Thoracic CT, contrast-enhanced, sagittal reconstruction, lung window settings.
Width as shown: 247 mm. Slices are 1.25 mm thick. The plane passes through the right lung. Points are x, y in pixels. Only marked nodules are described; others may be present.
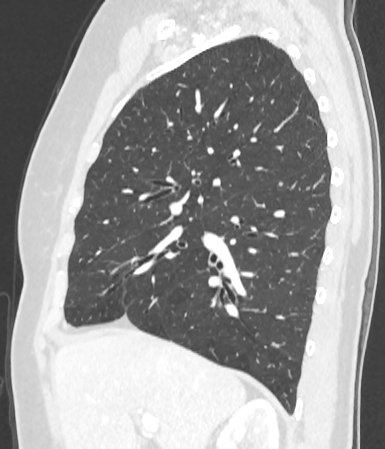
Description: Lung nodule in the mid zone of the right lung, posterior, about 4 mm. Position: (281, 184).
IMPRESSION: Right mid zone: lung nodule, 4 mm.